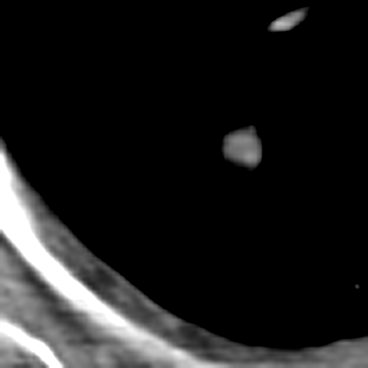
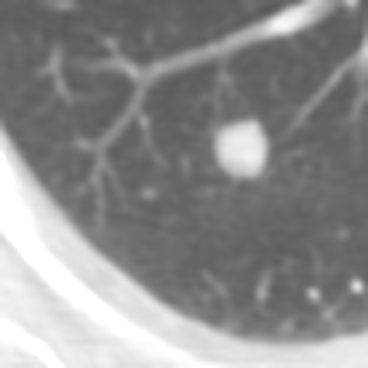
Thoracic CT, transverse slice, magnified, shown in a soft-tissue window and a lung window.
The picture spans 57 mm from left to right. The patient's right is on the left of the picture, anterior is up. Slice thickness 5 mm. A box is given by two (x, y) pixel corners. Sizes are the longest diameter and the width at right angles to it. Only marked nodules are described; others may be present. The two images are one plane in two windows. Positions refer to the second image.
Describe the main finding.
A solid nodule is seen in the lung, away from the chest wall; it measures about 1.0 x 1.0 cm on this slice.
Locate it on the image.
Its bounding box is (212, 118)-(268, 183).